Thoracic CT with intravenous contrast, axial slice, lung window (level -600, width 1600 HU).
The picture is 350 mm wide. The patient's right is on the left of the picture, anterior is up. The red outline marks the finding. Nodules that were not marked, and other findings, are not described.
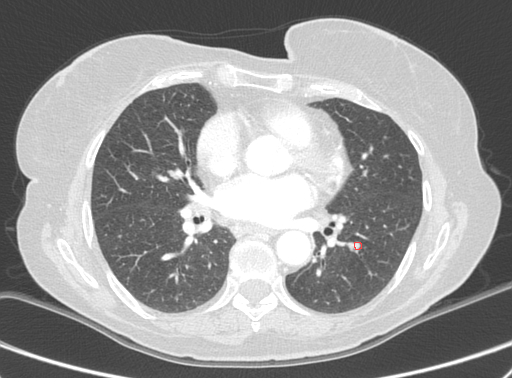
Nodule in the left mid lung, about 4 mm.